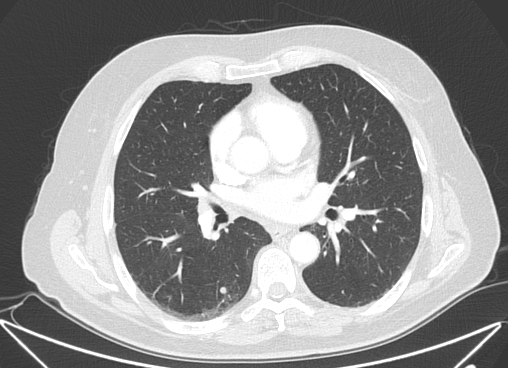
Chest CT with intravenous contrast, transverse slice, lung window (level -600, width 1500 HU).
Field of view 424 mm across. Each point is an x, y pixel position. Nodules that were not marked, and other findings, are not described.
On this image: Solid nodule in the mid zone of the right lung, posteriorly, away from the chest wall, about 6 mm. It is dense throughout, with no ground-glass part. Position: (223, 290).